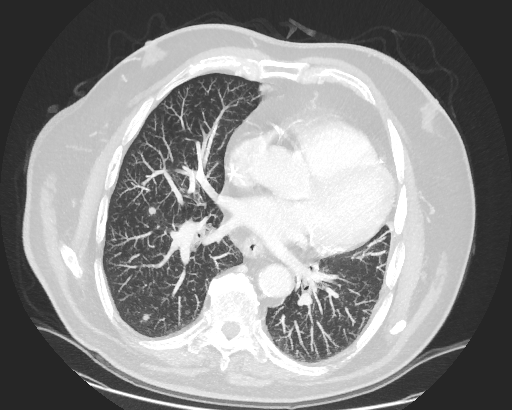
Thoracic CT, contrast-enhanced, axial MIP over 10 mm, lung window.
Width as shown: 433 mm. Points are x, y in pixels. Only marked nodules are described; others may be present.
FINDINGS: There are two pulmonary nodules on this projection. (1) Lung nodule, 0.5 x 0.4 cm, in the right lung, posteriorly, at (146, 317). (2) 0.6 x 0.6 cm solid lung nodule in the right lung, at (152, 210).
Summary: Multiple pulmonary nodules in the right lung, up to 0.6 cm here.